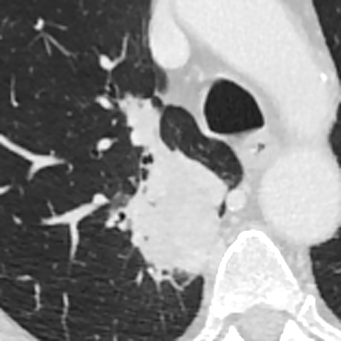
Chest CT, targeted transverse slice, lung window settings.
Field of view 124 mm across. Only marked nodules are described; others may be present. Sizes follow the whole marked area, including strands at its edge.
FINDINGS: There is a group of merging nodules or irregular mass in the lung, against the mediastinum or hilum, measuring about 67 by 40 mm. It is of uniform soft-tissue density and hides the vessels within it.